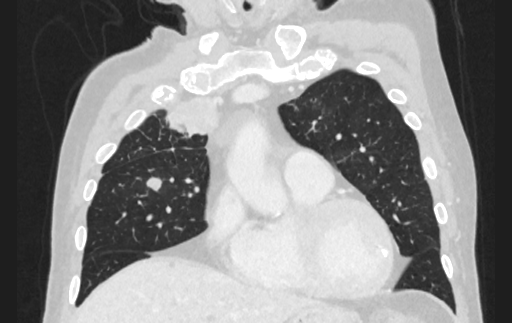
Thoracic CT, contrast-enhanced, coronal reformatted image, lung window settings.
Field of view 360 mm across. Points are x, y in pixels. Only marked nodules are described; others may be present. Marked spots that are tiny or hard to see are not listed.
Findings: Solid nodule in the right lung, about 10 x 9 mm. Position: (155, 183).